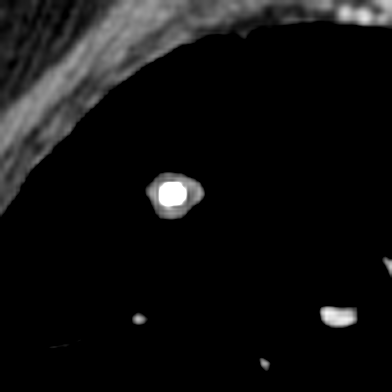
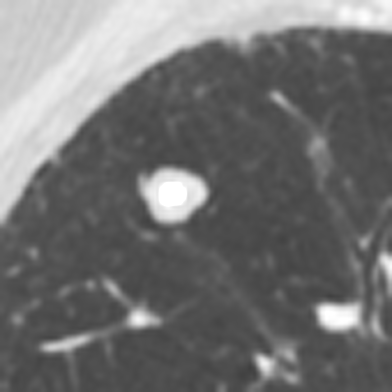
CT of the lungs, several views of one nodule.
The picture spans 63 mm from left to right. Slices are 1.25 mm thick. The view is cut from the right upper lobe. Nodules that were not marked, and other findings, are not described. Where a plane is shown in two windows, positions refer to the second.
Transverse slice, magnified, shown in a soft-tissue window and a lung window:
A rounded nodule is seen in the right upper lobe; it measures about 11 x 10 mm on this slice.
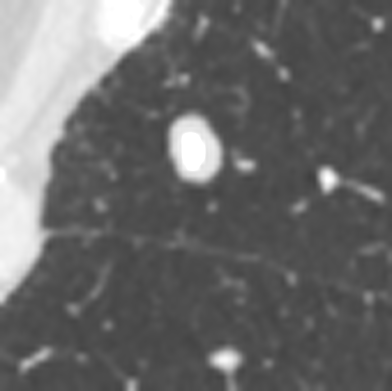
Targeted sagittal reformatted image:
Nodule in the right upper lobe, about 12 x 10 mm.
Summary: Nodule in the right upper lobe. It has a volume of about 620 mm³ and a craniocaudal extent of 12 mm.